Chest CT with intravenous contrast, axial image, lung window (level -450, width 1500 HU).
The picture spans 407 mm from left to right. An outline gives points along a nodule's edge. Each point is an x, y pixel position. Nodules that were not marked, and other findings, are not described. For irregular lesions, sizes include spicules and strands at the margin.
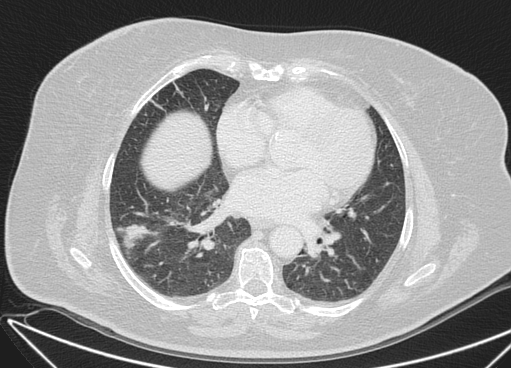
Description: Lung mass in the right lung, posteriorly, about 35 by 25 mm. Outline: (159, 232) (150, 231) (145, 226) (136, 224) (116, 229) (121, 235) (126, 254) (128, 254) (128, 252) (134, 247) (137, 240) (142, 241) (146, 234) (157, 235).